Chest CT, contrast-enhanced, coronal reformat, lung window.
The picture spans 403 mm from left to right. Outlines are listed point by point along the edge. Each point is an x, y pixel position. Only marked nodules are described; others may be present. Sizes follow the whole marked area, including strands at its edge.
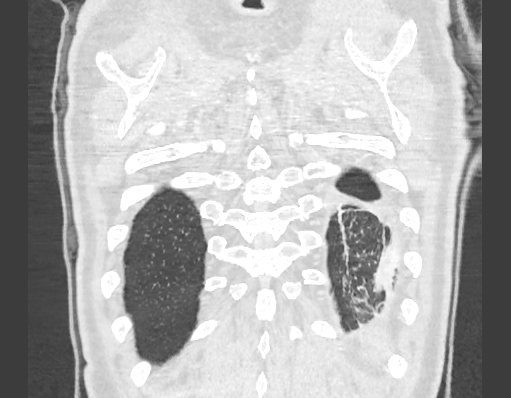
There is an irregularly shaped solid lesion in the left lower lobe, measuring about 45 x 18 mm. It is dense throughout, with no ground-glass part. Its edge follows (396, 243) (382, 252) (382, 259) (376, 273) (377, 287) (382, 286) (386, 290) (388, 299) (394, 297) (392, 278) (394, 268) (400, 259) (400, 249).